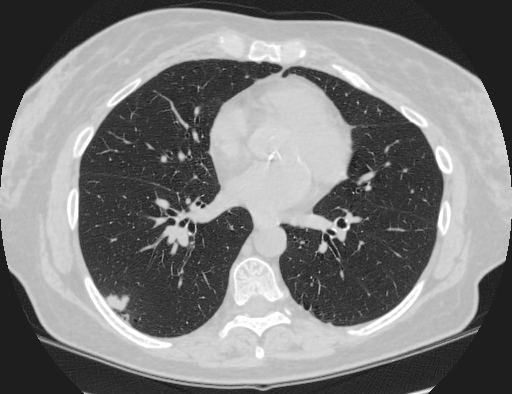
Thoracic CT, non-contrast, transverse slice, lung window (level -450, width 1500 HU).
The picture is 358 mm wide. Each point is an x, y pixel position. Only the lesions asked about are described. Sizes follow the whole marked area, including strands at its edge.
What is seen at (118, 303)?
Solid pulmonary nodule in the right lung, posteriorly, about 23 x 15 mm.